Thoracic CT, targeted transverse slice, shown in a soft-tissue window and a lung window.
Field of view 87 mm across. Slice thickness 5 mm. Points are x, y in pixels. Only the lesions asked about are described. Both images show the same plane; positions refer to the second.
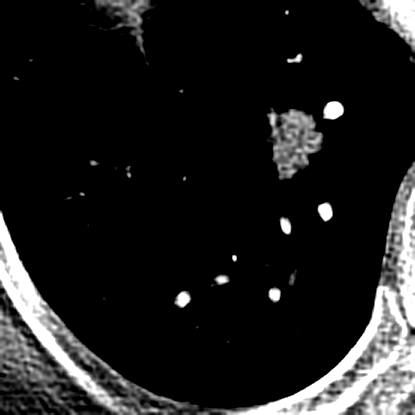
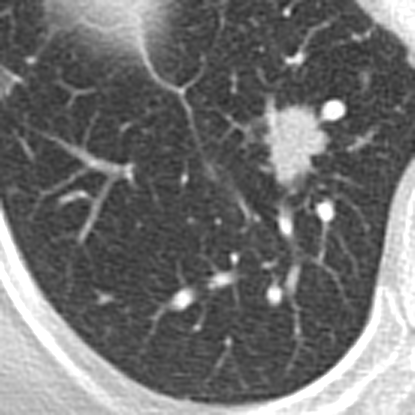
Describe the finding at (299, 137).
Solid nodule in the lung, away from the chest wall, about 1.9 x 1.3 cm.